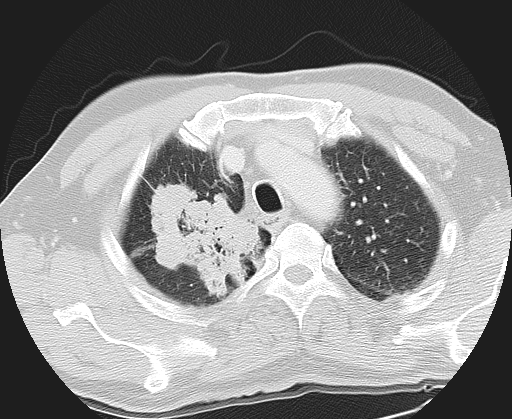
CT of the lungs, an overview slice, then enlarged views.
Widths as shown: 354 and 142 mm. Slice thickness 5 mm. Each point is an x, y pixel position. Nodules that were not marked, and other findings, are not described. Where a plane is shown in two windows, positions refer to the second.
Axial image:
This slice shows a solid mass of about 90 x 70 mm in the right apical zone, abutting the mediastinal or hilar structures. It lies at (214, 239).
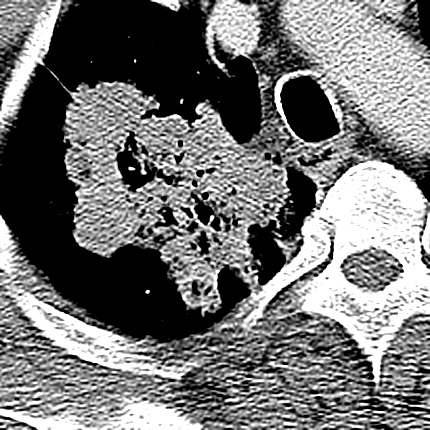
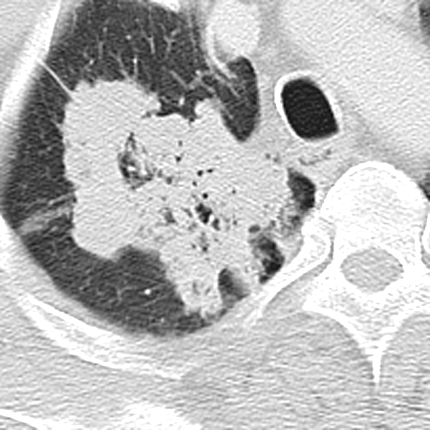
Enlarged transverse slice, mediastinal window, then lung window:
The mass measures about 90 x 70 mm here. A small air space lies inside it, an air bronchogram or a cavity.
IMPRESSION: Solid mass in the apical zone of the right lung, up to 90 mm on these images.